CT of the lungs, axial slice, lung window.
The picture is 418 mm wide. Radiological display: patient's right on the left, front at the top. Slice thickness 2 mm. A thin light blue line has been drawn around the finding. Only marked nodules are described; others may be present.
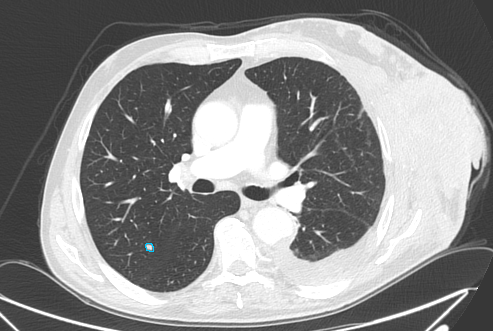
On this image: A lung nodule is seen in the right mid zone, posterior, away from the chest wall; it measures about 7 by 5 mm on this slice.
Summary: Right mid zone: lung nodule, 6 mm in average diameter.